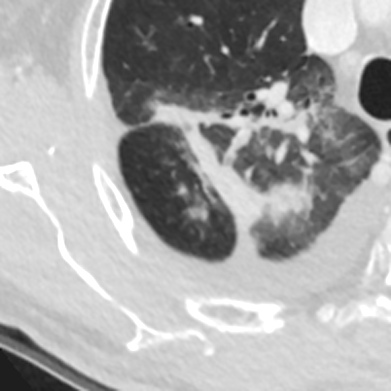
Thoracic CT, magnified axial image, lung window (level -450, width 1500 HU).
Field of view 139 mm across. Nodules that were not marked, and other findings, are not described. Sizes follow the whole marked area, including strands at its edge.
Findings: There is an irregular mass or group of merging nodules in the lung, measuring about 6.8 x 5.7 cm. It is larger on the slices below.